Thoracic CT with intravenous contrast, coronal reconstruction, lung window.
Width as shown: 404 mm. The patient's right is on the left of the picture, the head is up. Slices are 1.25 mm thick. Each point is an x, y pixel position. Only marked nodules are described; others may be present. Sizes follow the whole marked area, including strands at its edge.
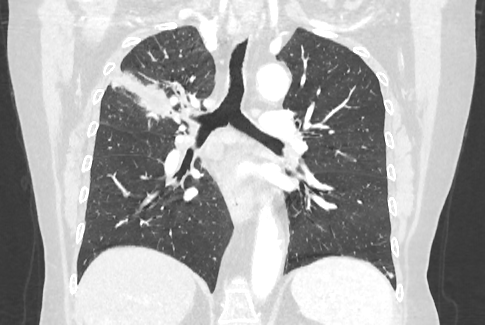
A band-like opacity is seen in the right upper lobe; it measures about 6.4 x 2.1 cm on this plane. It is of uniform soft-tissue density and hides the vessels within it. Location on the image: (154, 100).